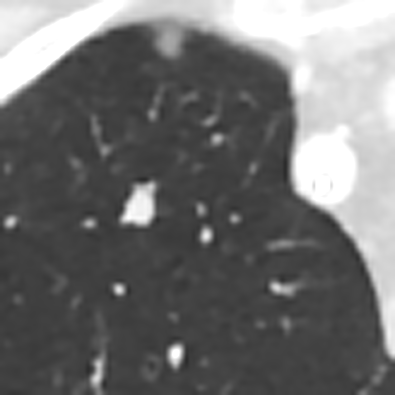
CT of the chest, targeted axial image, lung window (level -550, width 1400 HU).
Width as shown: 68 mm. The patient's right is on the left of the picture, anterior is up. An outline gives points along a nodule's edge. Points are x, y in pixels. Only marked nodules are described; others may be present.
Solid nodule in the lung, away from the chest wall, about 7 x 5 mm. Outline: 150,188 142,188 126,204 127,220 137,225 152,220 158,196.